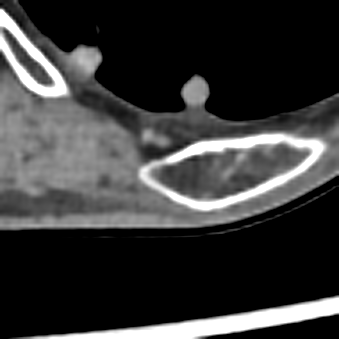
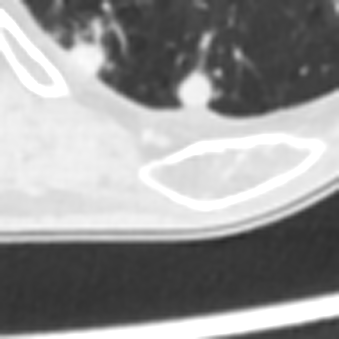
Thoracic CT, enlarged transverse slice, shown in a soft-tissue window and a lung window.
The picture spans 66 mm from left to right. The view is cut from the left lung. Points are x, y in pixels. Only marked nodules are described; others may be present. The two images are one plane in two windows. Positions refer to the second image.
Description: This slice shows at least two nodules. (1) 1.2 x 0.8 cm irregular nodule or cluster of touching nodules in the left lung, at (91, 57). (2) 0.8 x 0.7 cm solid lung nodule in the left lung, in contact with the chest wall pleura, at (196, 91).
Conclusion: Multiple pulmonary nodules, up to 1.2 cm here.